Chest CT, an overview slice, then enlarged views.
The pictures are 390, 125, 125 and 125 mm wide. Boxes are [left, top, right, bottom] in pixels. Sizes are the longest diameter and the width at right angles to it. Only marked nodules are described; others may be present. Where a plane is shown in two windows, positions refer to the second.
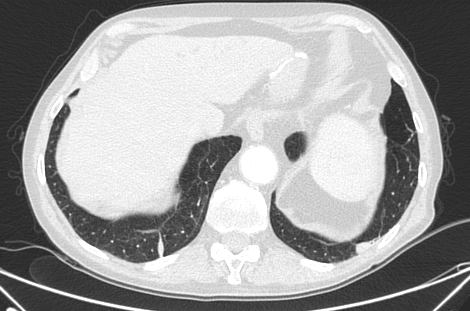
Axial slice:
This slice shows an elongated solid nodule of about 18 by 8 mm in the basal zone of the left lung, posteriorly, against the costal pleura. Location on the image: [355, 241, 373, 254].
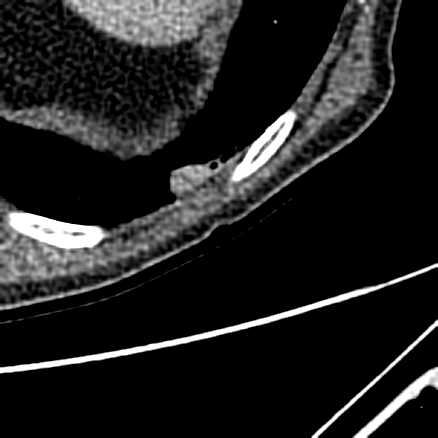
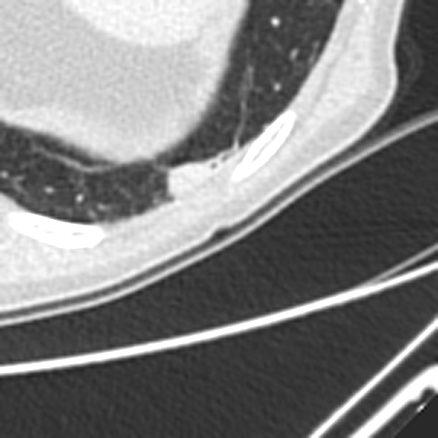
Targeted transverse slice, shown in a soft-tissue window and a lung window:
There is a solid nodule in the lung, abutting the pleura, measuring about 18 by 8 mm. Position: [165, 160, 219, 199].
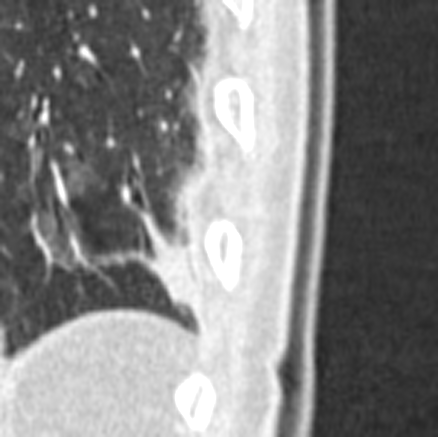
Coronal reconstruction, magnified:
This plane shows a solid nodule of about 29 by 12 mm in the lung. Location on the image: [152, 234, 203, 323].
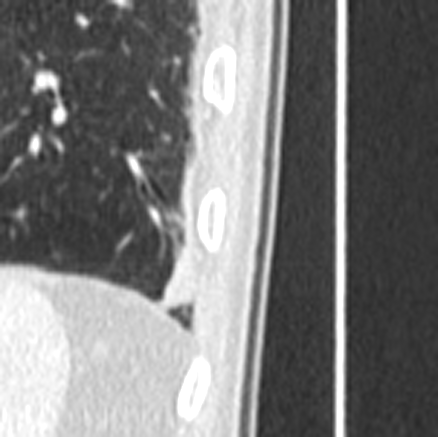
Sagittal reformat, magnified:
This plane shows a solid nodule of about 18 by 8 mm in the lung. It lies within [165, 246, 194, 307].
Impression: Solid nodule in the left basal lung. It measures 18 by 8 mm on its widest slice and 31 mm from top to bottom, volume about 2 mL.